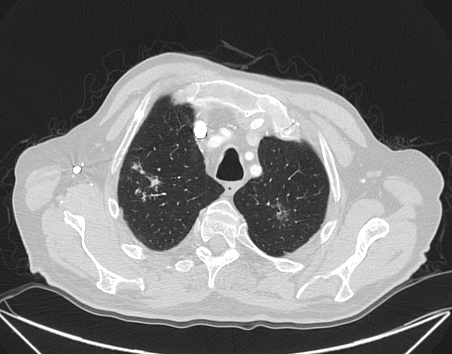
CT of the lungs with intravenous contrast, transverse slice, lung window.
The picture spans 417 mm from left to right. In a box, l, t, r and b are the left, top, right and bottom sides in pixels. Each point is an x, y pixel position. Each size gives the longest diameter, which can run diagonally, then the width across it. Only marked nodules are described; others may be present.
- Findings: There are three pulmonary nodules on this slice. (1) Pulmonary nodule, 0.6 x 0.4 cm, in the right upper zone, at (135, 165). (2) Pulmonary nodule, 0.5 x 0.4 cm, in the right upper zone, surrounded by aerated lung, at (141, 171). (3) Solid pulmonary nodule, 0.9 x 0.7 cm, in the right apical lung, within l=151, t=179, r=159, b=186.
- Impression: Multiple pulmonary nodules in the right lung, up to 0.9 cm here.